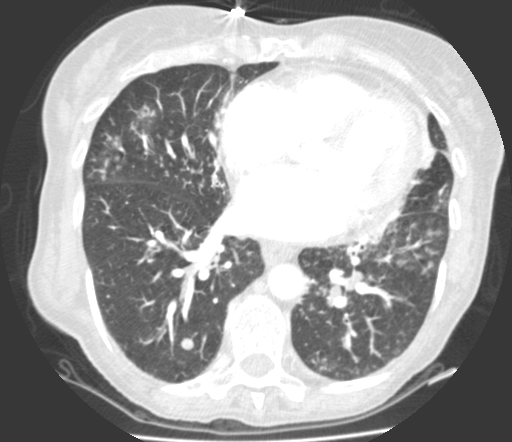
Thoracic CT with intravenous contrast, an overview slice, then enlarged views.
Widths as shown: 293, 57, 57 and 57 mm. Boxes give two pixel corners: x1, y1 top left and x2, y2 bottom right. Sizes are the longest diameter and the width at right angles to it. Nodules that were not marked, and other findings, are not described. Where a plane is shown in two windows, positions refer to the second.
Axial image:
Round solid pulmonary nodule in the right lung, posterior, about 0.9 x 0.8 cm. Its bounding box is x1=181 y1=338 x2=194 y2=351.
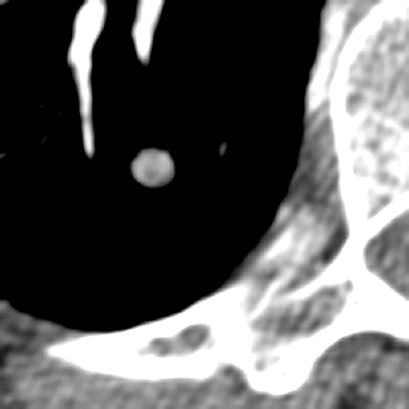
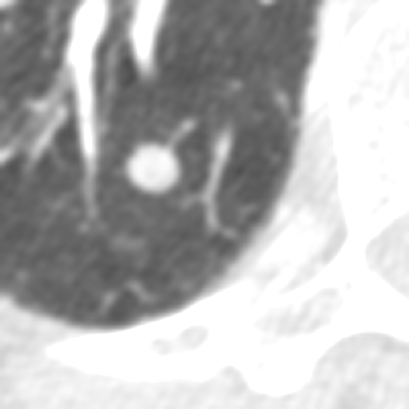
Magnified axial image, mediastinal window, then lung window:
About 0.9 x 0.8 cm here. It lies within x1=127 y1=143 x2=183 y2=199.
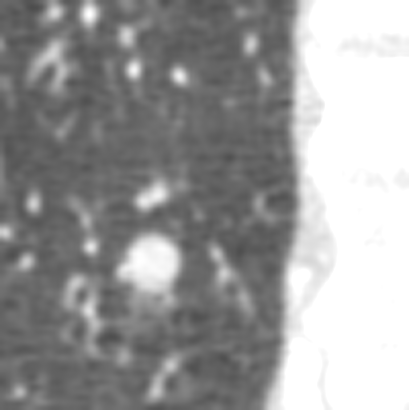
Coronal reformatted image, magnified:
It measures about 1.0 x 0.8 cm on this plane. Position: x1=128 y1=230 x2=183 y2=299.
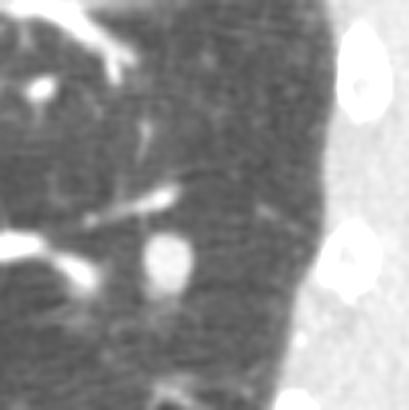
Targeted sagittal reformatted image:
About 1.0 x 0.8 cm here. Position: x1=144 y1=230 x2=196 y2=299.
Conclusion: Solid pulmonary nodule in the right lung. It is 0.9 x 0.8 cm at its widest and spans 10 mm craniocaudally.